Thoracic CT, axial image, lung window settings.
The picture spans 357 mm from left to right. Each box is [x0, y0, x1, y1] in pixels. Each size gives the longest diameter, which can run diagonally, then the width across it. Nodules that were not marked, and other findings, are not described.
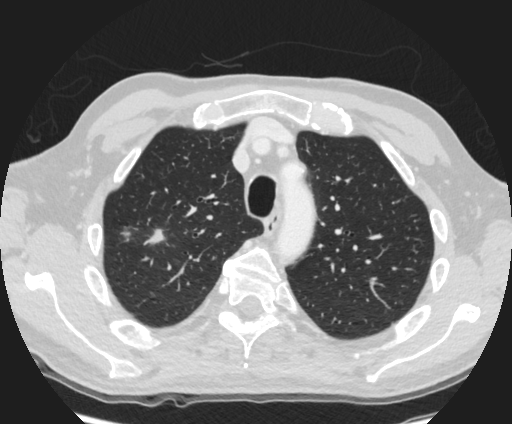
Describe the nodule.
Solid lesion in the right upper lobe, about 15 x 9 mm.
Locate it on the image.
Position: [144, 230, 163, 244].